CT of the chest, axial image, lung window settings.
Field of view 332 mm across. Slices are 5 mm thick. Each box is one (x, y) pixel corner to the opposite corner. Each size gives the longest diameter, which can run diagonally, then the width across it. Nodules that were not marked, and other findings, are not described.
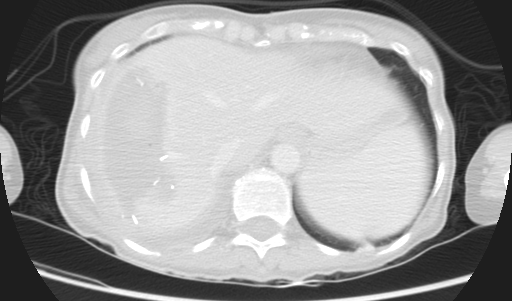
This slice shows a solid lesion of about 14 x 5 mm in the left lung, posteriorly. It lies within (354, 243) to (374, 251).